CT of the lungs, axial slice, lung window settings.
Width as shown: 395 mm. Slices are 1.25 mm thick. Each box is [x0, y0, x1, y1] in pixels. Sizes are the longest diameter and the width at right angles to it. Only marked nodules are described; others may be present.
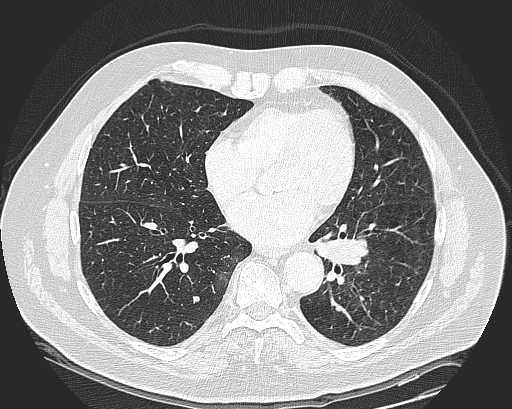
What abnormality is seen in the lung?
This slice shows a solid mass of about 25 x 18 mm in the left lung.
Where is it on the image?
Location on the image: [338, 242, 366, 264].